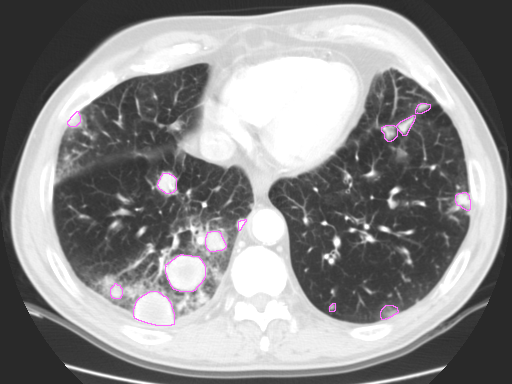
Chest CT, contrast-enhanced, axial slice, lung window settings.
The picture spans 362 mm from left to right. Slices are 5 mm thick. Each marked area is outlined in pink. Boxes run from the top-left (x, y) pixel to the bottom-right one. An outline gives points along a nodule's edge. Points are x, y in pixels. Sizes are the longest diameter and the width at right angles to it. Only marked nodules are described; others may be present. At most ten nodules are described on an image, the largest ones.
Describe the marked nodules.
At least 12 nodules are seen on this slice. (1) Nodule, 11 by 7 mm, in the right lower zone, within (68, 112) to (79, 125). (2) 10 by 8 mm nodule in the right lower zone, posteriorly, within (111, 284) to (121, 297). (3) 30 by 24 mm solid mass in the right lower lobe, posteriorly, within (134, 292) to (173, 324). (4) Nodule, 14 by 13 mm, in the lower zone of the right lung, within (158, 174) to (175, 192). (5) 28 by 26 mm solid nodule in the right lower lobe, posterior, within (166, 255) to (204, 290). (6) Nodule, 15 by 14 mm, in the right lower lung, posteriorly, within (206, 232) to (225, 250). (7) Nodule, 12 by 8 mm, in the lower zone of the left lung, posteriorly, within (381, 306) to (397, 318). (8) 11 by 11 mm cluster of touching nodules or irregular nodule in the left lower lung, anterior, away from the chest wall, outline 414,116 401,122 396,128 393,126 386,126 382,128 382,130 385,133 385,137 388,140 392,139 396,135 397,127 403,134 405,134. (9) Nodule, 11 by 6 mm, in the left lower lung, anteriorly, close to the pleura, within (416, 104) to (429, 112). (10) Nodule, 13 by 10 mm, in the lower zone of the left lung, within (456, 193) to (469, 209).